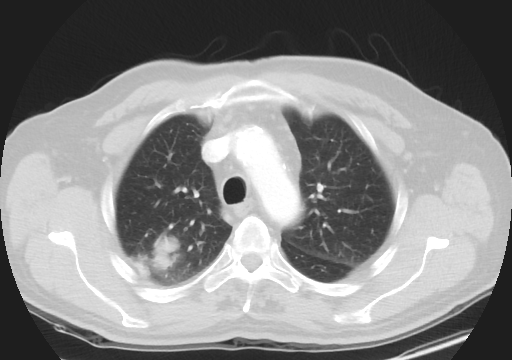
CT of the chest, contrast-enhanced, transverse slice at the level of the upper lung zones, lung window (level -450, width 1500 HU).
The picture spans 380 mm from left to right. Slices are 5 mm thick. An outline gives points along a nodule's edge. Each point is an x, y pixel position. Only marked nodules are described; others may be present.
{"findings": "There is a solid mass in the right upper zone, posteriorly, measuring about 4.0 x 2.7 cm.", "position": "Its edge follows 176,238 159,238 151,250 151,257 142,253 130,257 143,277 162,274 172,268 181,248."}